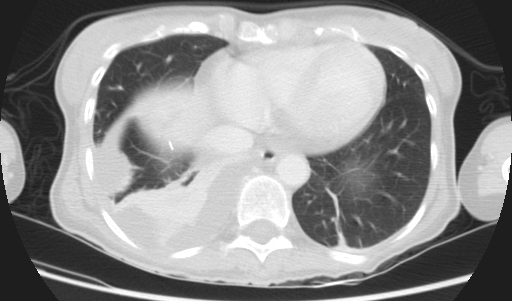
Chest CT, contrast-enhanced, four axial slices from top to bottom, lung window settings.
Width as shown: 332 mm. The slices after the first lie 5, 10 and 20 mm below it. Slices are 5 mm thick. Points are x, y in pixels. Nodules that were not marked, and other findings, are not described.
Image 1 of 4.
Oval solid lesion in the right lung, posterior, about 38 by 21 mm. It is of uniform soft-tissue density and hides the vessels within it. It lies at (116, 174).
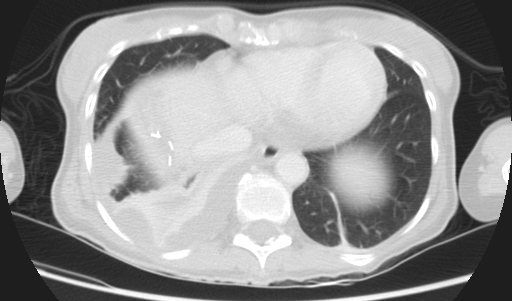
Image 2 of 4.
This slice shows a solid lesion of about 42 by 24 mm in the right lung, posterior. Position: (114, 169).
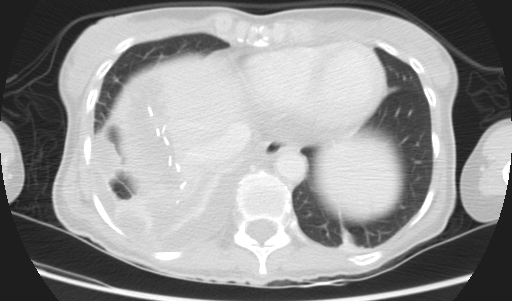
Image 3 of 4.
There are two pulmonary lesions on this slice. (1) Solid lesion, 37 by 18 mm, in the right lung, posterior, at (106, 157). (2) Solid lesion, 18 by 7 mm, in the left lung, posterior, at (347, 245).
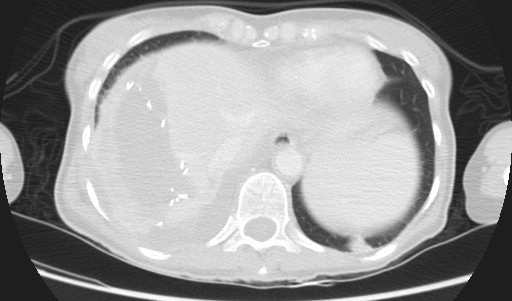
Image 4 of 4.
This slice shows a solid lesion of about 18 by 10 mm in the left lung, posterior. Position: (358, 245).
IMPRESSION: Two lesions are seen on these slices, one in each lung.